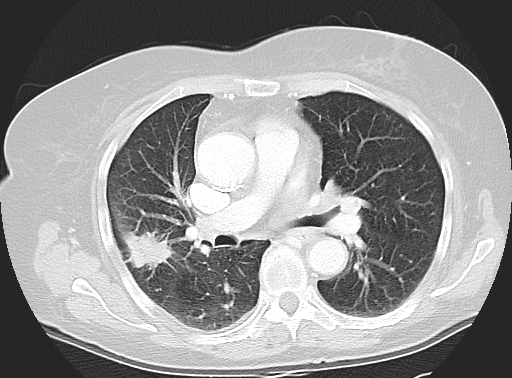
Thoracic CT, transverse slice, lung window settings.
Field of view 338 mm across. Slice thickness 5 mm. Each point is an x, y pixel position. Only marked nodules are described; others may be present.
This slice shows a solid mass of about 30 by 24 mm in the mid zone of the right lung, peripheral. It is of uniform soft-tissue density and hides the vessels within it. It lies about 4 mm from the chest wall pleura. It lies at (143, 251).